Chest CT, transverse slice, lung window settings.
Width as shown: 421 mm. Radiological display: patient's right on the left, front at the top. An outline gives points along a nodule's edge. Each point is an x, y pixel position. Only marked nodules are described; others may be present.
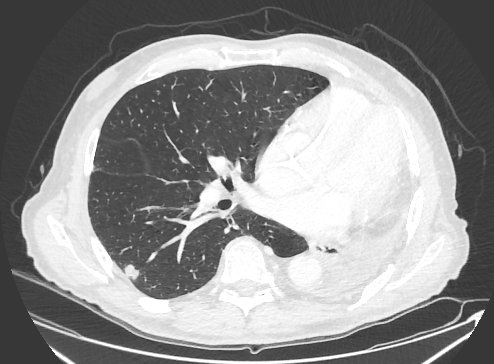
Description: This slice shows a solid nodule of about 14 by 11 mm in the right lung, posteriorly, abutting the pleura. It is dense throughout, with no ground-glass part. Outline: 129,265 126,267 125,271 127,276 131,276 132,280 135,280 138,277 139,272 138,270 135,270 132,265.